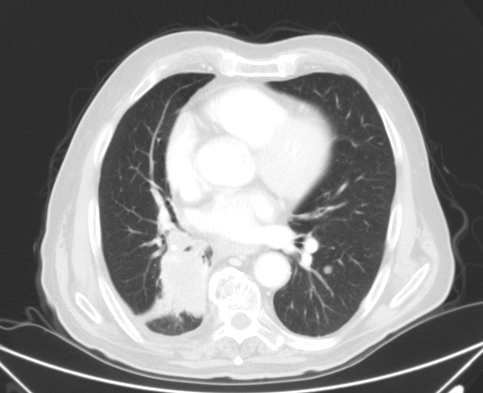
Thoracic CT, contrast-enhanced, transverse slice, lung window settings.
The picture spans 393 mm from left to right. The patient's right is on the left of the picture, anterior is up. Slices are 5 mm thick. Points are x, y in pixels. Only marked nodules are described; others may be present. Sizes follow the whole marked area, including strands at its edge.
At least two lesions are seen on this slice. (1) 83 by 62 mm irregular mass or group of merging nodules in the right lower lobe, posteriorly, at (185, 270). (2) Nodule, 8 by 6 mm, in the left lung, posterior, away from the chest wall, at (327, 270).